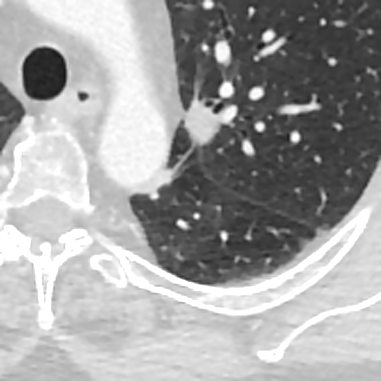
CT of the chest, enlarged axial image, lung window (level -450, width 1500 HU).
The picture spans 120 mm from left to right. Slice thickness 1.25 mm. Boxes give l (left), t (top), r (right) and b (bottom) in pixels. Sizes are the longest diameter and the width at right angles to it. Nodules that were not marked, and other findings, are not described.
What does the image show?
Solid nodule in the lung, about 1.3 x 1.1 cm.
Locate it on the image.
Its bounding box is l=187, t=104, r=220, b=145.